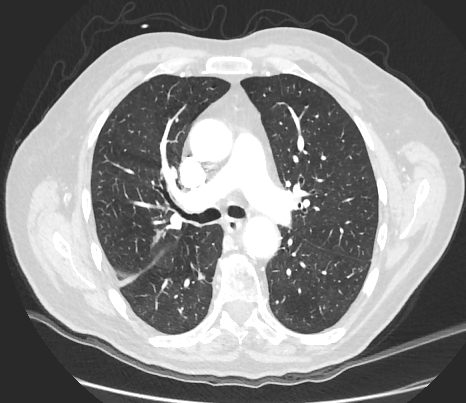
CT of the lungs, transverse slice, lung window (level -550, width 1400 HU).
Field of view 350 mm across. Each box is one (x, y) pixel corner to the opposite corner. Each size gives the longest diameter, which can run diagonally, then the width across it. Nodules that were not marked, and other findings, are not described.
Findings: This slice shows a solid nodule of about 7 mm in the right lung, posteriorly. It is dense throughout, with no ground-glass part. Its bounding box is (198, 271) to (205, 280).
Conclusion: Right lung: solid nodule, 7 mm.